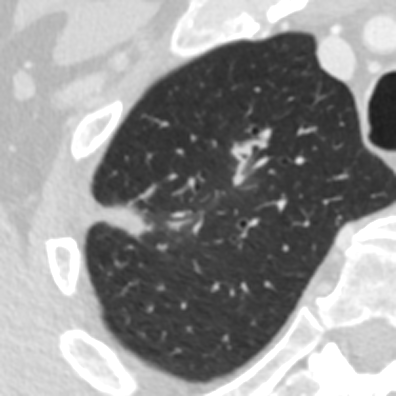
CT of the lungs, series of four enlarged axial images, cranial to caudal, lung window.
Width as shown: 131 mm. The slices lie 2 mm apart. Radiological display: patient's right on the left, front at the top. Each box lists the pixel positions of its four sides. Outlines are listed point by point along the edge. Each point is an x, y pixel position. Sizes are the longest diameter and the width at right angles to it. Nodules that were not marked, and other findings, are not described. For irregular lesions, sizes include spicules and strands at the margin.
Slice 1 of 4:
There is a solid lesion in the lung, abutting the pleura, measuring about 26 x 19 mm. It is of uniform soft-tissue density and hides the vessels within it. Its outline runs through (90, 178) (82, 197) (80, 232) (84, 243) (85, 235) (96, 222) (105, 222) (131, 237) (145, 235) (150, 228) (132, 209) (111, 211) (96, 203).
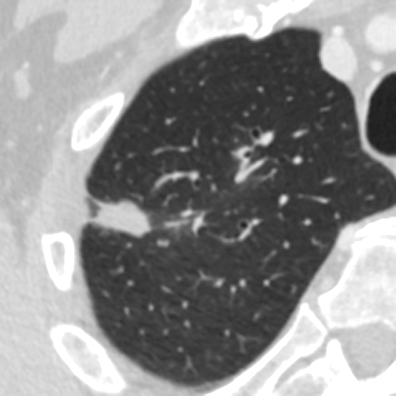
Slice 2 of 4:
A solid lesion is seen in the lung, abutting the pleura; it measures about 23 x 13 mm on this slice. Position: left=85, top=197, right=151, bottom=237.
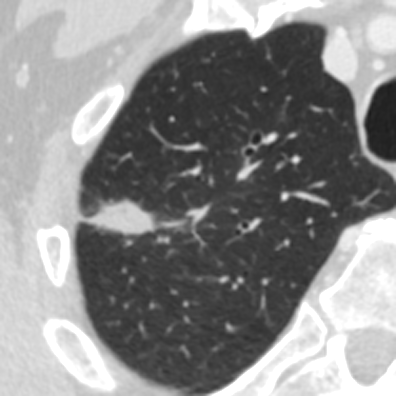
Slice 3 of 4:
A solid lesion is seen in the lung; it measures about 24 x 11 mm on this slice. Position: left=81, top=202, right=153, bottom=235.
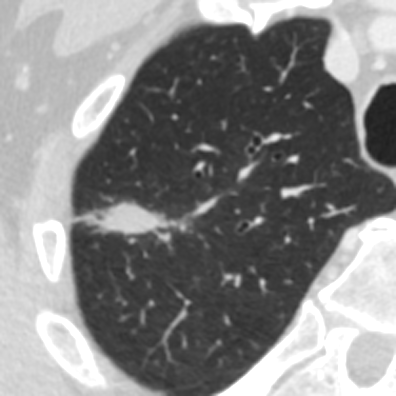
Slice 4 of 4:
A solid lesion is seen in the lung; it measures about 29 x 10 mm on this slice. Position: left=75, top=204, right=163, bottom=233.
IMPRESSION: Solid lesion in the lung, up to 29 mm on these images.